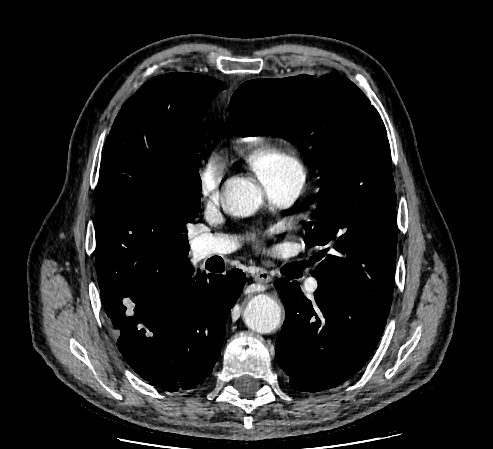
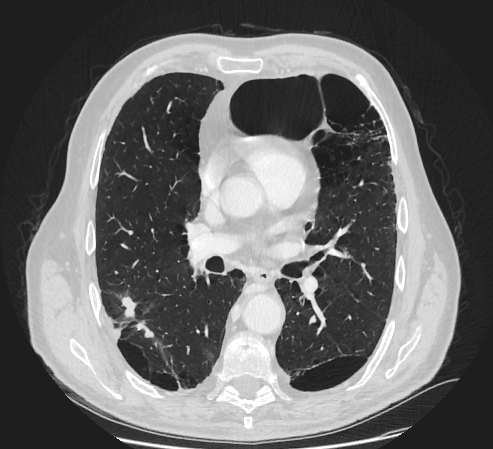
Chest CT, contrast-enhanced, transverse slice, shown in a soft-tissue window and a lung window.
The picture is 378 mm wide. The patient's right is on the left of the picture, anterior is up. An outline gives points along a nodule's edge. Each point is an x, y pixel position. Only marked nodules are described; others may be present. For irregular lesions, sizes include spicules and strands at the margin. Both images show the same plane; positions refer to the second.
At least two nodules are seen on this slice. (1) 18 by 12 mm solid nodule in the right mid lung, posteriorly, close to the pleura, outline 123,298 122,306 126,308 124,311 126,317 134,318 135,317 134,308 136,303 134,303 129,297. (2) 18 by 10 mm irregular nodule or cluster of touching nodules in the right mid zone, posterior, subpleural, outline 137,322 135,325 137,329 145,330 144,335 145,338 154,337 154,333 145,326 144,321.